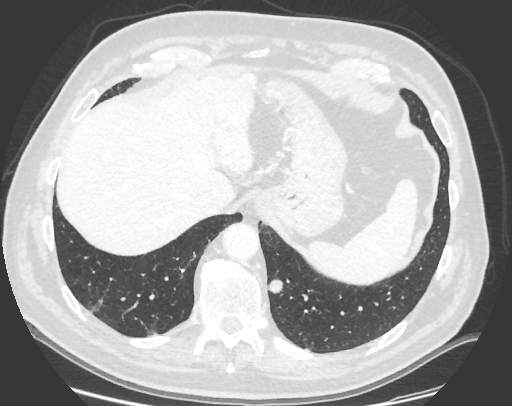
Chest CT, contrast-enhanced, series of six axial images, cranial to caudal, lung window.
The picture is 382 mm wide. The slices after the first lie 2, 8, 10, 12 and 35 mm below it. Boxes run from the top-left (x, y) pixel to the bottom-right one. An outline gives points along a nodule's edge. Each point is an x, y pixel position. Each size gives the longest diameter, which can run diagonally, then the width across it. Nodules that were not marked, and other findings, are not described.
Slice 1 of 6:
This slice shows a solid nodule of about 12 by 11 mm in the basal zone of the left lung, posteriorly. Its edge follows 276,280 269,285 269,290 274,294 279,294 283,288 283,284 280,280.
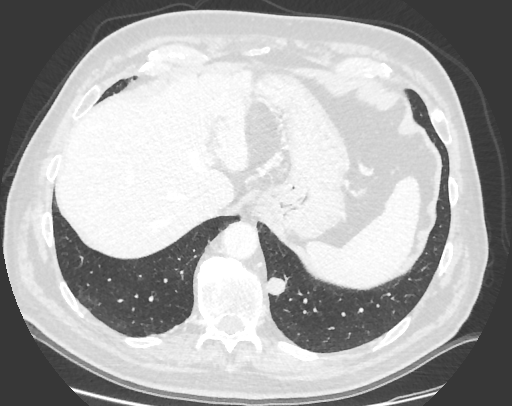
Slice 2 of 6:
This slice shows a round solid nodule of about 15 by 14 mm in the basal zone of the left lung, posterior. It is dense throughout, with no ground-glass part. Outline: 274,277 269,281 267,286 267,291 272,295 277,295 285,291 285,285 283,280.
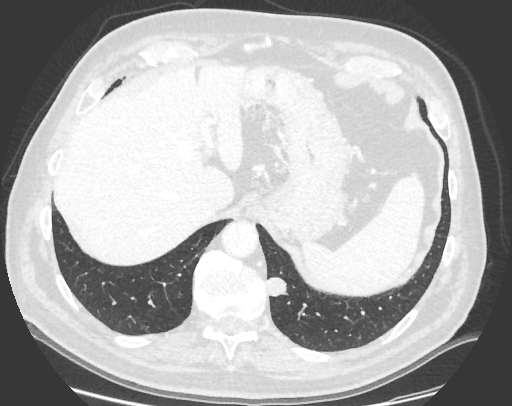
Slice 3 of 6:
This slice shows a solid nodule of about 18 by 15 mm in the basal zone of the left lung, posterior. Its outline runs through 266,283 268,294 273,296 287,295 286,284 281,279 272,278.
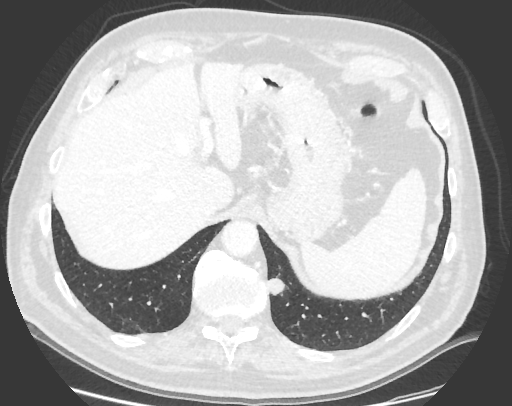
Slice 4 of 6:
This slice shows a solid nodule of about 14 by 13 mm in the left basal lung, posterior. Its outline runs through 272,279 267,282 267,284 272,294 277,295 284,290 285,286 278,279.
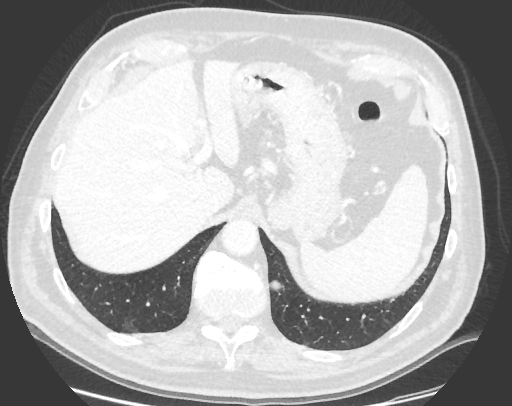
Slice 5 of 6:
A solid nodule is seen in the basal zone of the left lung, posteriorly; it measures about 9 mm on this slice. It is larger on the slices above. Location on the image: (270, 281) to (281, 291).
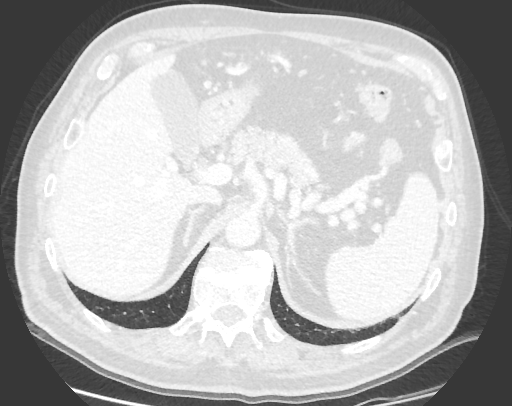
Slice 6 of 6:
No nodule is marked on this slice.
Conclusion: Solid nodule in the left basal lung. It measures 18 by 15 mm on its widest slice and 15 mm from top to bottom, volume about 2 mL.